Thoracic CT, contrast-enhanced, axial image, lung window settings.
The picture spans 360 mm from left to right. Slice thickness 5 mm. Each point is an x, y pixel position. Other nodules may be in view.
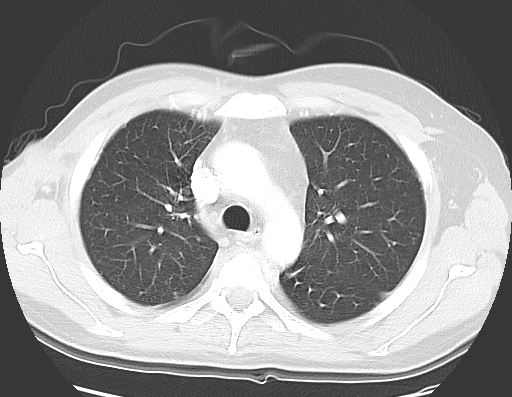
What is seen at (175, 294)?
Nodule in the right upper zone, posteriorly, close to the pleura, about 5 x 3 mm. Distance to the pleura is about 4 mm.
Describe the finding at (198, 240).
Nodule in the upper zone of the right lung, about 4 x 2 mm.
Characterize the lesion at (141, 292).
Nodule in the right upper lung, posteriorly, subpleural, about 4 mm. Distance to the pleura is about 6 mm.